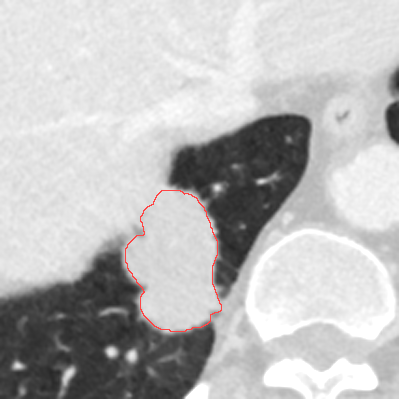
Thoracic CT, axial image, magnified, lung window settings.
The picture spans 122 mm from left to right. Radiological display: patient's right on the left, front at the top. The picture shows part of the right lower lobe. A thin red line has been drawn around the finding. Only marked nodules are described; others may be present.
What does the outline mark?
There is a solid mass in the right lower lobe, measuring about 4.3 x 2.8 cm.